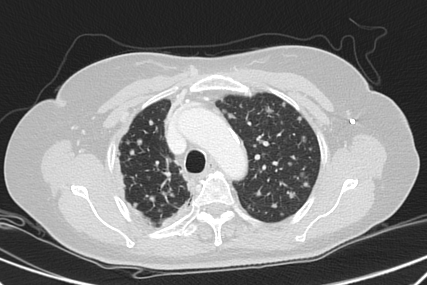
Thoracic CT, contrast-enhanced, axial image, lung window settings.
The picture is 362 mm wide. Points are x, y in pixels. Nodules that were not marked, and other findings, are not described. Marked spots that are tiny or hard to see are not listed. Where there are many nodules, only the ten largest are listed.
Findings: At least 12 nodules are seen on this slice. (1) Nodule, 4 mm, anterior, at (225, 111). (2) 7 mm irregular nodule or cluster of touching nodules, anterior, at (231, 115). (3) 4 mm nodule in the upper zone of the left lung, posterior, away from the chest wall, at (259, 193). (4) Irregular nodule or cluster of touching nodules, 6 mm, in the left upper lung, anterior, at (270, 111). (5) 5 by 3 mm nodule in the left upper zone, posteriorly, at (274, 205). (6) Nodule, 6 by 4 mm, in the left upper zone, posteriorly, peripheral, at (292, 196). (7) Nodule, 6 by 4 mm, in the left upper lung, anterior, in contact with the chest wall pleura, at (300, 118). (8) Nodule, 5 mm, in the left upper zone, peripheral, at (302, 174). (9) 6 by 4 mm nodule in the upper zone of the left lung, at (304, 139). (10) 5 mm nodule in the upper zone of the left lung, close to the pleura, at (306, 184).
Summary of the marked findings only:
Multiple pulmonary nodules, up to 7 mm here.